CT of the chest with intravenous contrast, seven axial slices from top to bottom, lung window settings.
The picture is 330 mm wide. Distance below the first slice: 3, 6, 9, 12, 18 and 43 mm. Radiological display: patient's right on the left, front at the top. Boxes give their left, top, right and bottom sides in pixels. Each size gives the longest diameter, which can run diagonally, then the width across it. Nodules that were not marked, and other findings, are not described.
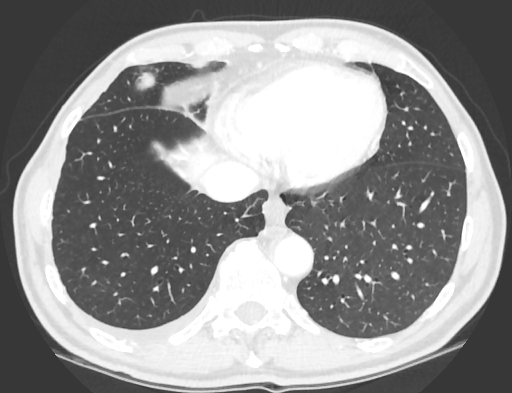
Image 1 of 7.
This slice shows a solid lung nodule of about 8 mm in the right basal lung, anteriorly. It is larger on the slices below. Its bounding box is left=143, top=74, right=152, bottom=85.
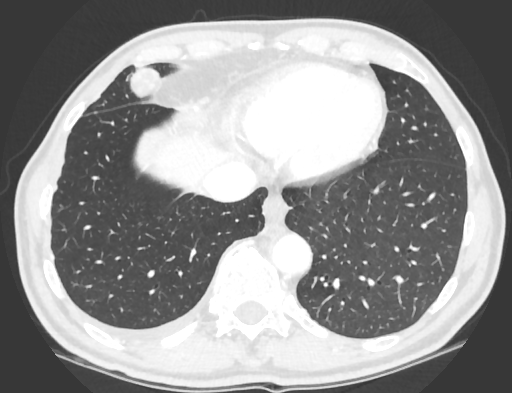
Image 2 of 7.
There is a solid lung nodule in the basal zone of the right lung, anterior, measuring about 19 by 16 mm. Position: left=132, top=70, right=158, bottom=95.
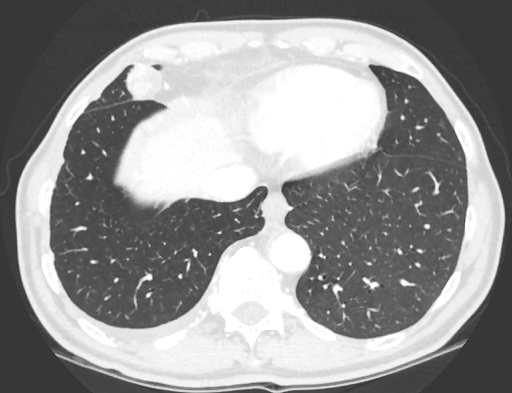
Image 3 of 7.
There is a solid lung nodule in the right basal lung, anteriorly, measuring about 24 by 22 mm. It is of uniform soft-tissue density and hides the vessels within it. It lies within left=128, top=64, right=162, bottom=98.
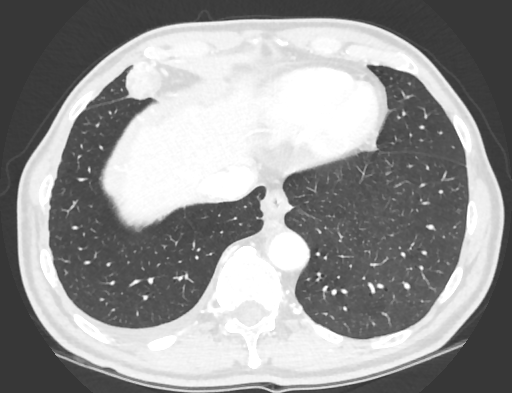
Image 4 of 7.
There is a solid lung nodule in the right basal zone, anterior, measuring about 26 by 23 mm. Its bounding box is left=128, top=61, right=161, bottom=98.
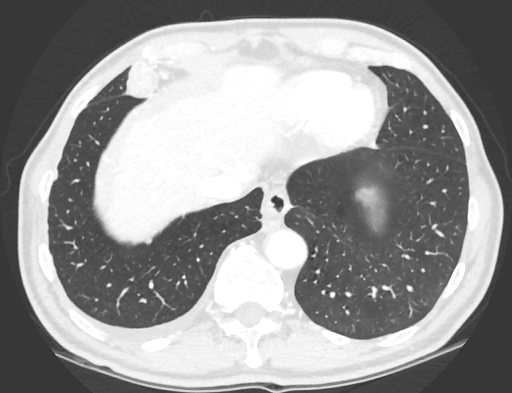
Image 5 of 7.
This slice shows a solid lung nodule of about 25 by 23 mm in the basal zone of the right lung, anteriorly. Position: left=128, top=61, right=159, bottom=98.
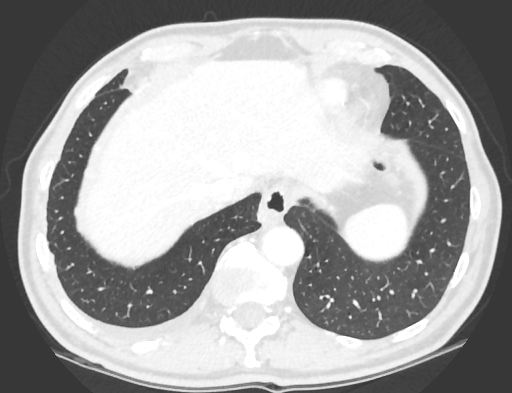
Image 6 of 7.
Solid lung nodule in the basal zone of the right lung, anteriorly, about 17 by 13 mm. This slice passes near its lower edge. Location on the image: left=123, top=71, right=146, bottom=90.
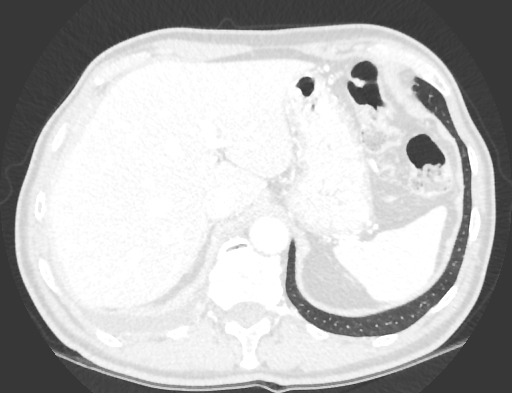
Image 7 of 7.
No nodule is recorded at this level.
IMPRESSION: Solid lung nodule in the right basal zone. It has a volume of about 5.4 mL and a craniocaudal extent of 19 mm.